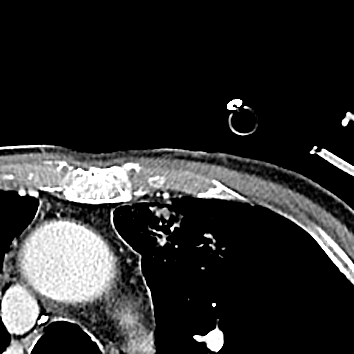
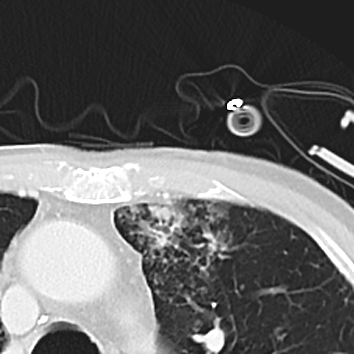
CT of the lungs, targeted axial slice, shown in a soft-tissue window and a lung window.
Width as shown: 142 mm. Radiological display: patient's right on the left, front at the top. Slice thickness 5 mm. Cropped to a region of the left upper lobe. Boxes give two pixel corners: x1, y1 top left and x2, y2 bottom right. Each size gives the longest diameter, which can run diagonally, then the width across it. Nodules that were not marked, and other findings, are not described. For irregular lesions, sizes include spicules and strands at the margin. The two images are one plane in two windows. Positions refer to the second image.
Findings: A group of merging nodules or irregular mass is seen in the left upper lobe, abutting the pleura; it measures about 45 by 26 mm on this slice. Location on the image: x1=123 y1=201 x2=231 y2=258.